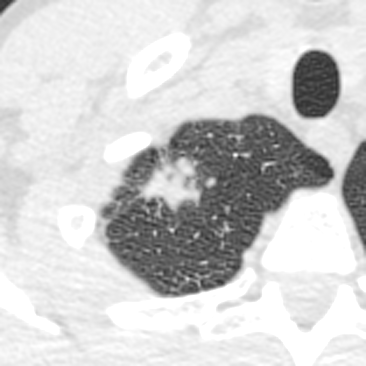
Chest CT, six magnified axial slices from top to bottom, lung window (level -600, width 1500 HU).
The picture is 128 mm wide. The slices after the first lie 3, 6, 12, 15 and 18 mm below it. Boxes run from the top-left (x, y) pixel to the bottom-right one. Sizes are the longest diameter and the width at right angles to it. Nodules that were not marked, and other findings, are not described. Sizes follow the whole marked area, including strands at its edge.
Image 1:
This slice shows a solid nodule of about 23 x 20 mm in the lung. Position: (138, 156) to (202, 211).
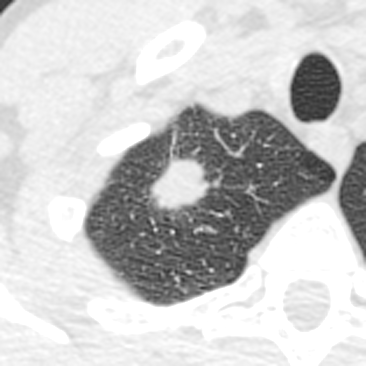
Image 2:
Solid nodule in the lung, about 22 x 18 mm. Position: (149, 159) to (211, 211).
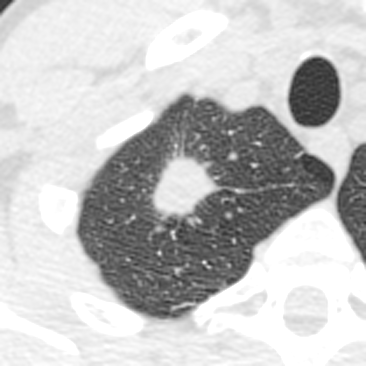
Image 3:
Solid nodule in the lung, about 25 x 20 mm. It is of uniform soft-tissue density and hides the vessels within it. Position: (154, 156) to (219, 218).
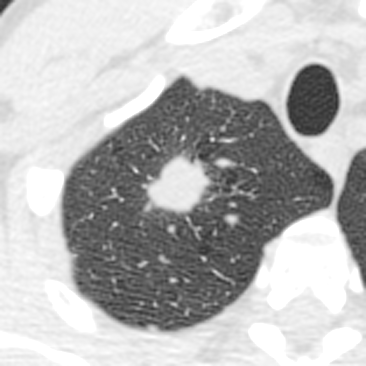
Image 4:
There is a solid nodule in the lung, measuring about 24 x 19 mm. Position: (147, 156) to (211, 216).
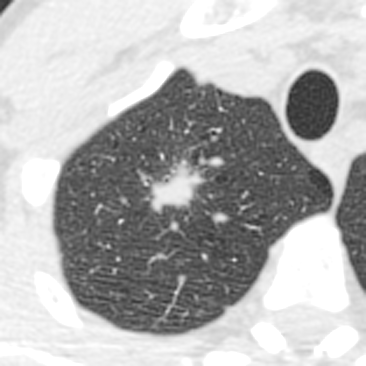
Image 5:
A solid nodule is seen in the lung; it measures about 21 x 15 mm on this slice. It lies within (152, 161) to (204, 213).
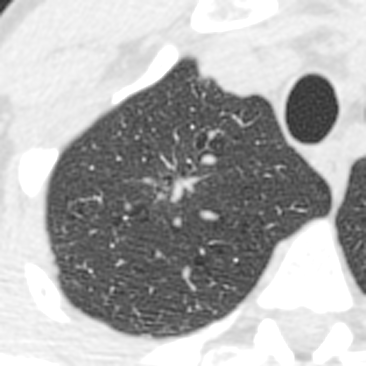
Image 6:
This slice shows a solid nodule of about 12 x 7 mm in the lung. It is larger on the slices above. Its bounding box is (170, 180) to (198, 202).
Impression: Solid nodule in the lung. It has a volume of about 5.4 mL and a craniocaudal extent of 20 mm.